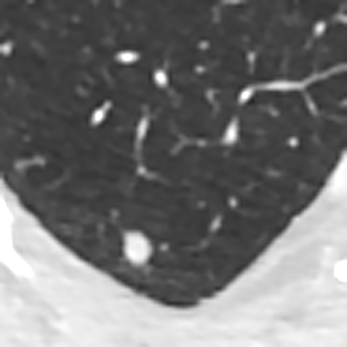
CT of the chest, targeted transverse slice, lung window.
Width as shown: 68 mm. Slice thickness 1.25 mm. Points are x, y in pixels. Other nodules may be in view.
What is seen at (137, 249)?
Solid nodule in the lung, peripheral, about 0.7 x 0.6 cm.